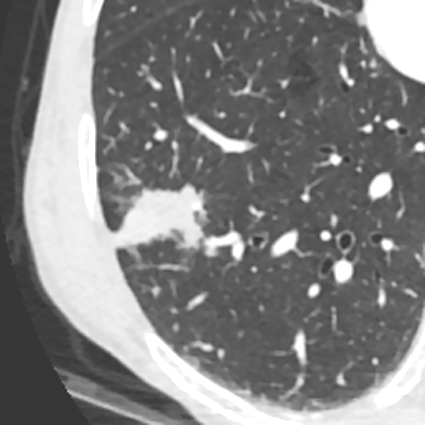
CT of the chest, targeted axial image, lung window settings.
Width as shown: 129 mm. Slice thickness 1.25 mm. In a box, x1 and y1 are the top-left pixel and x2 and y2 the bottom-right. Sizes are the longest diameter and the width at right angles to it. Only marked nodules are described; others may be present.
Description: A solid nodule is seen in the lung; it measures about 27 by 21 mm on this slice. It is of uniform soft-tissue density and hides the vessels within it. Position: x1=121 y1=190 x2=198 y2=244.